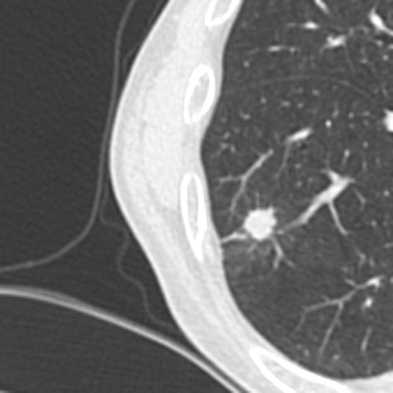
CT of the lungs, targeted axial image, lung window settings.
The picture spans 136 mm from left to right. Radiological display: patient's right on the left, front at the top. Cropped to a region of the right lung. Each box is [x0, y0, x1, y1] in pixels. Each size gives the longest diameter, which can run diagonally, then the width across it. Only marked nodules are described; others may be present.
- Findings: There is a solid nodule in the right lung, measuring about 1.3 x 1.1 cm. It is larger on the slices below.
- Position: [245, 209, 276, 242].